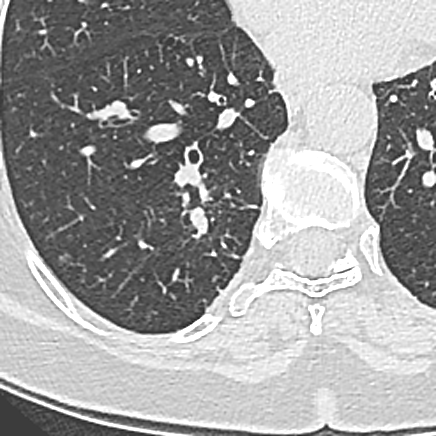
Thoracic CT, series of seven magnified axial images, cranial to caudal, lung window.
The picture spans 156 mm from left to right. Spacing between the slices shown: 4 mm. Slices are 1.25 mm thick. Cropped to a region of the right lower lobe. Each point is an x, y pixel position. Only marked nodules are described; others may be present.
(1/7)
Solid pulmonary nodule in the right lower lobe, about 9 x 6 mm. Location on the image: (199, 219).
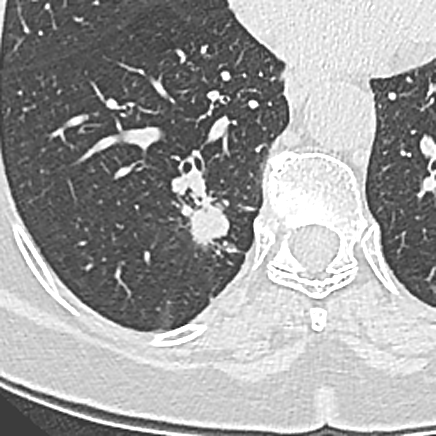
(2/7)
It measures about 15 x 13 mm on this slice.
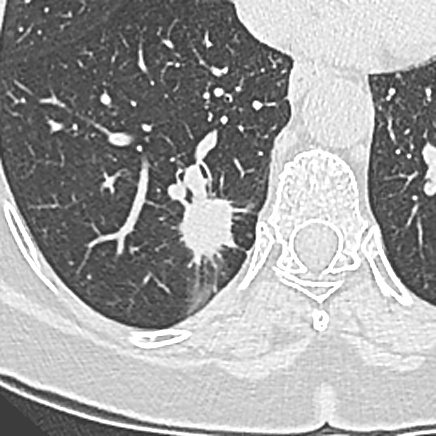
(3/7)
About 24 x 20 mm here. It is dense throughout, with no ground-glass part.
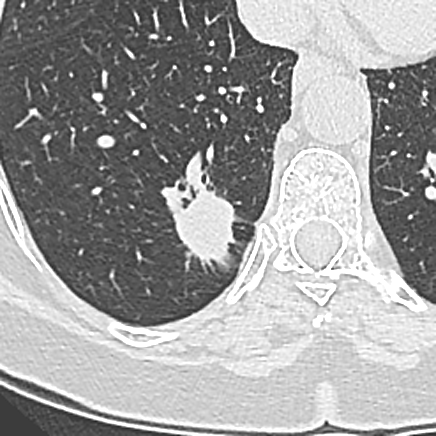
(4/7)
About 25 x 22 mm here.
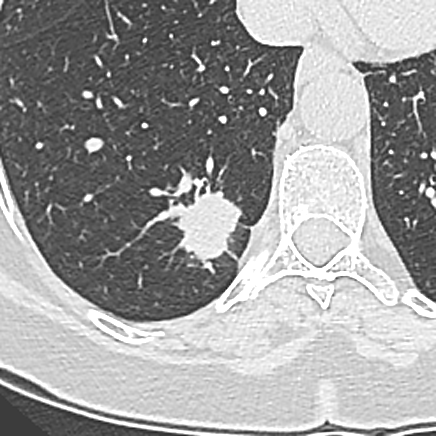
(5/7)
At this level it is about 25 x 21 mm.
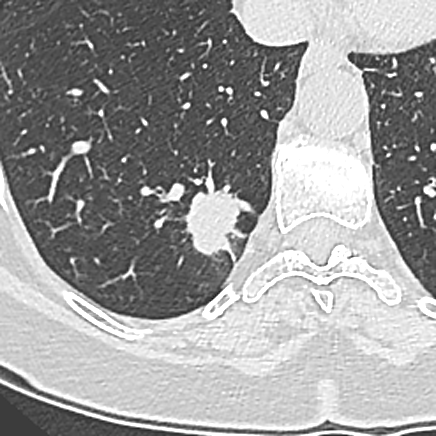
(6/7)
The pulmonary nodule measures about 23 x 18 mm here.
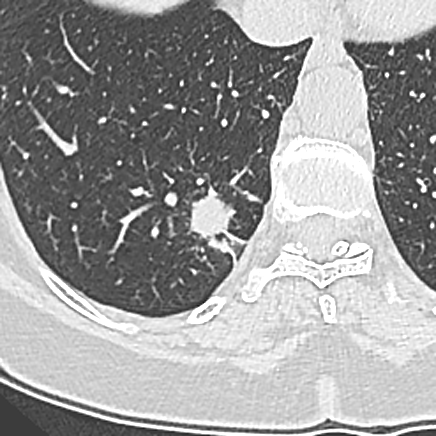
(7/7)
At this level it is about 15 x 15 mm.
Summary: Solid pulmonary nodule in the right lower lobe, up to 25 mm on these images.